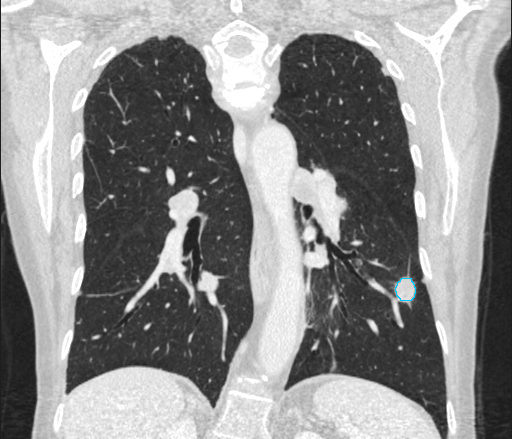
CT of the chest, coronal reformat, lung window settings.
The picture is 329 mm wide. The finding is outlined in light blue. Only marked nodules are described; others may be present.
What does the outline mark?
Solid nodule in the lower zone of the left lung, about 1.4 x 1.3 cm.
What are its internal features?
It is dense throughout, with no ground-glass part.